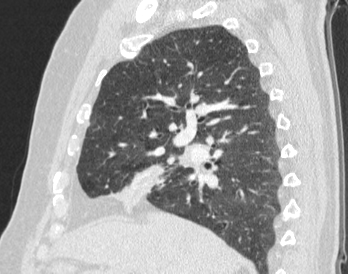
CT of the chest, contrast-enhanced, sagittal reconstruction, lung window.
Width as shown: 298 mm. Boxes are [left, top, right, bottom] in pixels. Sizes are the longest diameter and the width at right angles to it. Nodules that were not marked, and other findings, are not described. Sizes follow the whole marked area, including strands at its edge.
Description: A solid mass is seen in the lung, anterior; it measures about 55 x 22 mm on this plane. It is of uniform soft-tissue density and hides the vessels within it. Position: [104, 168, 163, 199].
Impression: 55 mm solid mass in the lung.